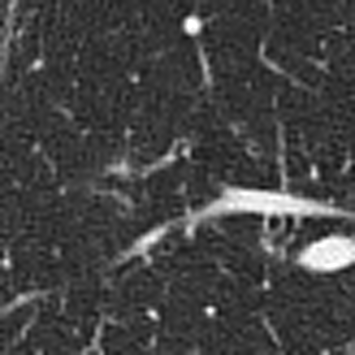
Thoracic CT, three enlarged axial slices from top to bottom, lung window (level -450, width 1500 HU).
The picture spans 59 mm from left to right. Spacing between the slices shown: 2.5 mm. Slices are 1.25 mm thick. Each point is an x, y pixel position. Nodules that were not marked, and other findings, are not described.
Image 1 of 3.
A nodule is seen in the lung; it measures about 5 mm on this slice. This slice passes near its upper edge. Position: (124, 172).
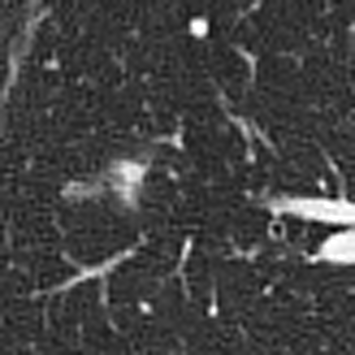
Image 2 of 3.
It measures about 9 mm on this slice. Position: (126, 179).
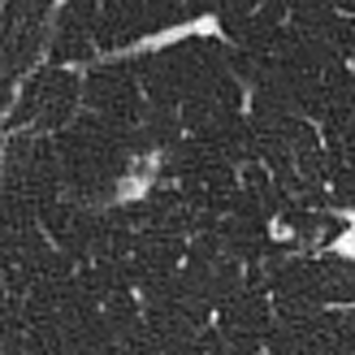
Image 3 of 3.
It measures about 10 by 6 mm on this slice.
Conclusion: Part-solid nodule in the lung, up to 10 mm on these images.